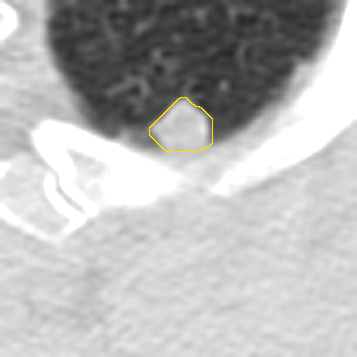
CT of the chest, targeted transverse slice, lung window.
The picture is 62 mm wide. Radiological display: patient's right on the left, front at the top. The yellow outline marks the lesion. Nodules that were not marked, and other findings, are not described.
Solid nodule in the lung, abutting the pleura, about 1.1 x 0.9 cm.